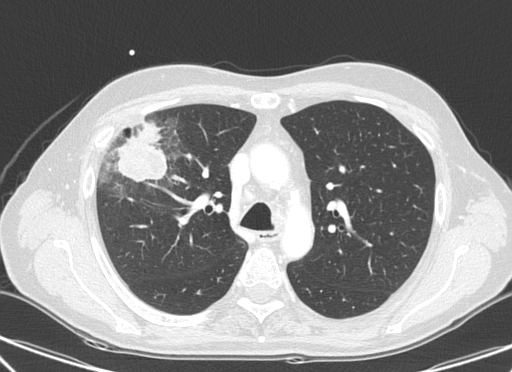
Chest CT, contrast-enhanced, axial slice through the upper lungs, lung window.
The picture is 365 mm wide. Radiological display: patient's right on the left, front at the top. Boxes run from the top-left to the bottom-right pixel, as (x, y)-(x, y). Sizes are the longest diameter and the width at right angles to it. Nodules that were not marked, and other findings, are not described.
FINDINGS: Solid mass in the upper zone of the right lung, anteriorly, about 43 by 38 mm. Position: (117, 123)-(166, 181).